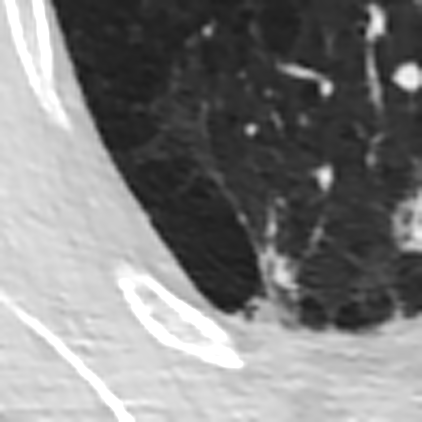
Thoracic CT, series of four enlarged axial images, cranial to caudal, lung window.
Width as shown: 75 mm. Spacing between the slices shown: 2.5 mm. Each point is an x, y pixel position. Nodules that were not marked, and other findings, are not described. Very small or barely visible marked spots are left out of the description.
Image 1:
This slice shows a solid nodule of about 8 mm in the lung. Position: (276, 268).
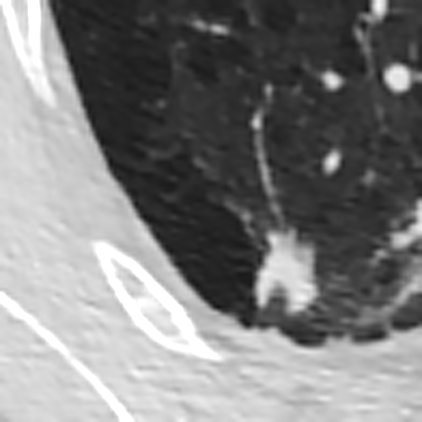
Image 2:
A solid nodule is seen in the lung, peripheral; it measures about 16 by 14 mm on this slice.
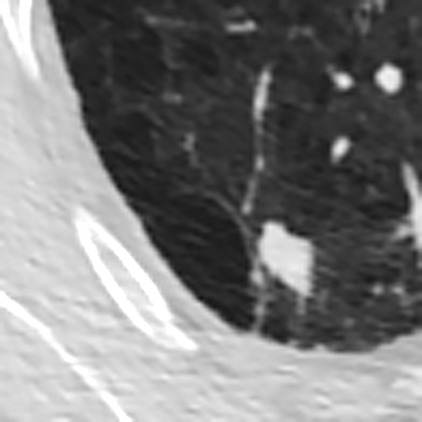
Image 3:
Lobulated or irregular solid nodule in the lung, peripheral, about 16 by 13 mm.
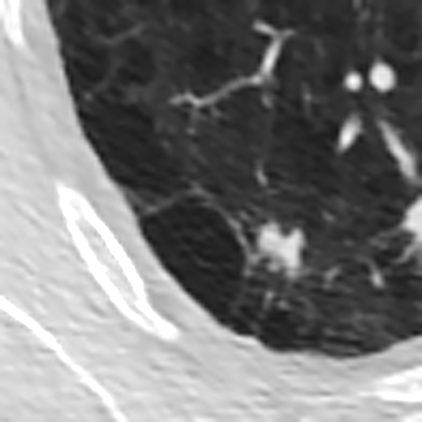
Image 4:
There is a solid nodule in the lung, measuring about 10 by 8 mm.
Impression: Solid nodule in the lung, up to 16 mm on these images.